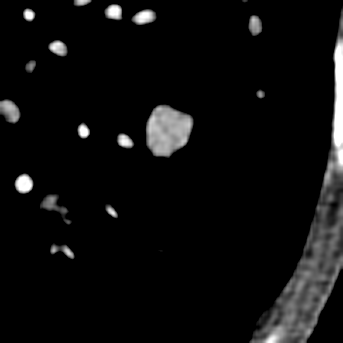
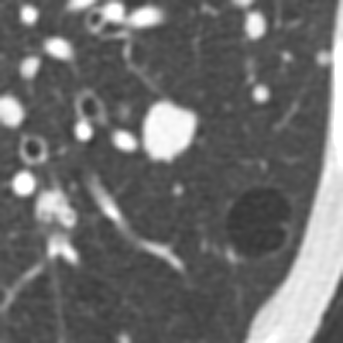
CT of the chest, one nodule in several planes.
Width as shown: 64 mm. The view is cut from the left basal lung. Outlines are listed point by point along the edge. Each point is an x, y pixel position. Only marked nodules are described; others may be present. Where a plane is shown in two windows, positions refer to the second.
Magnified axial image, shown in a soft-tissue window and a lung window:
A solid nodule is seen in the left basal zone, away from the chest wall; it measures about 11 x 11 mm on this slice. It is of soft-tissue attenuation, about 70 HU. Its edge follows 159,103 148,117 147,145 159,160 173,160 194,146 198,119 190,110.
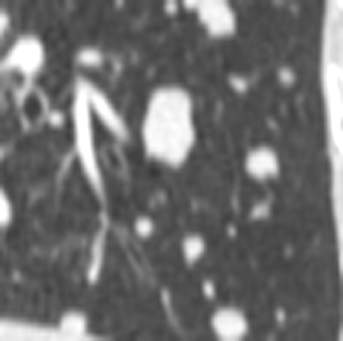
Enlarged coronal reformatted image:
It measures about 14 x 10 mm on this plane. Outline: 157,91 147,128 151,150 164,159 184,159 194,137 187,93.
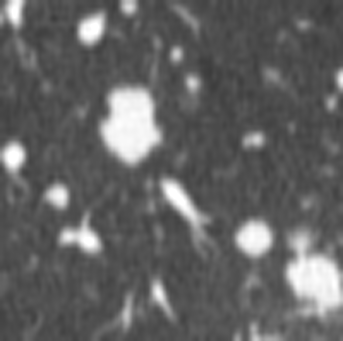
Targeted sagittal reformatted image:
About 14 x 12 mm here. Outline: 115,91 106,140 126,159 137,159 161,144 160,131 153,125 152,97 148,91.
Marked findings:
Solid nodule in the left basal lung. It is 11 x 11 mm at its widest and spans 13 mm craniocaudally.